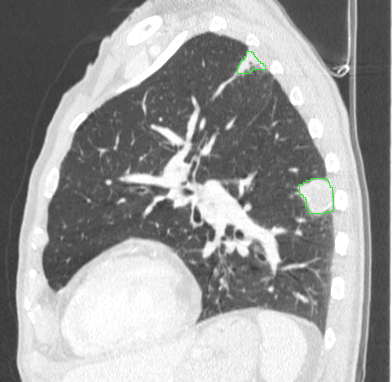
CT of the chest, sagittal reconstruction, lung window.
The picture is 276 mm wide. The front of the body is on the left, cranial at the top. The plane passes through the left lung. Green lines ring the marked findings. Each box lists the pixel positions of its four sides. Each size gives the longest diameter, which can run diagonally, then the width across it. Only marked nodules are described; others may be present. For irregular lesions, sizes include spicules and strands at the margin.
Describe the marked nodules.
This plane shows two pulmonary nodules. (1) Solid nodule, 19 by 14 mm, in the left lung, posterior, within left=238, top=52, right=264, bottom=72. (2) Solid lung mass, 28 by 25 mm, in the left lung, posteriorly, within left=300, top=179, right=332, bottom=212.